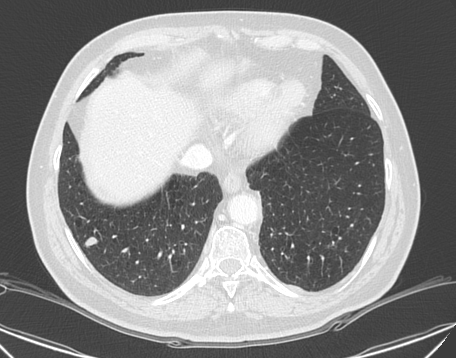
CT of the lungs with intravenous contrast, whole-chest slice followed by magnified views.
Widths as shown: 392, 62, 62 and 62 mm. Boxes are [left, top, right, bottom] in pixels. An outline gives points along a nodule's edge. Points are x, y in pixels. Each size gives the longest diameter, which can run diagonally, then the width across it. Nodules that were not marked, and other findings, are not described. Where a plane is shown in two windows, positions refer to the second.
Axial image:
This slice shows an ovoid solid lung nodule of about 1.0 x 0.6 cm in the right lower lobe, posteriorly, close to the pleura. Position: [87, 238, 97, 245].
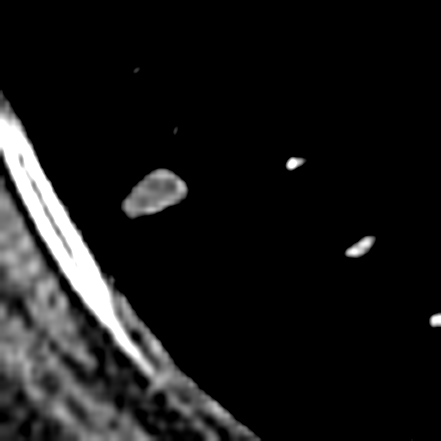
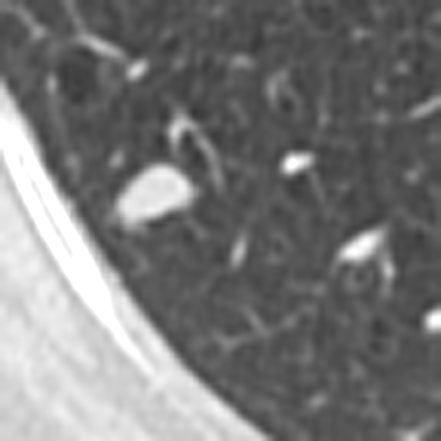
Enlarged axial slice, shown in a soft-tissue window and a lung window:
The lung nodule measures about 1.0 x 0.6 cm here. It lies about 6 mm from the chest wall pleura. Its edge follows 193,184 174,172 156,172 130,197 129,216 155,219 185,207 195,197.
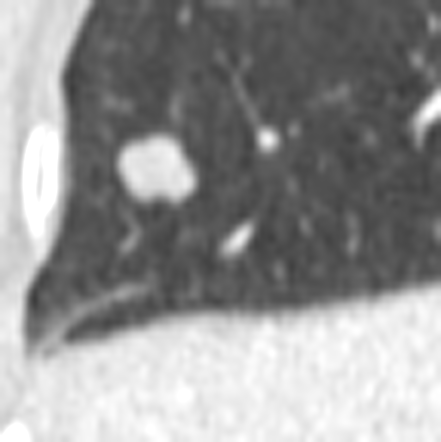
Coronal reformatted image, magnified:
About 1.0 x 0.8 cm here. Its outline runs through 127,157 132,178 151,191 194,179 175,136 151,136.
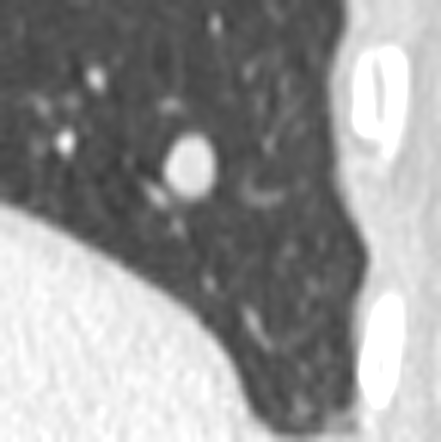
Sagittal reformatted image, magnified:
At this level it is about 0.9 x 0.7 cm. It lies within [172, 135, 213, 191].
Conclusion: Solid lung nodule in the right lower lobe. It is 1.0 x 0.6 cm at its widest and spans 8 mm craniocaudally.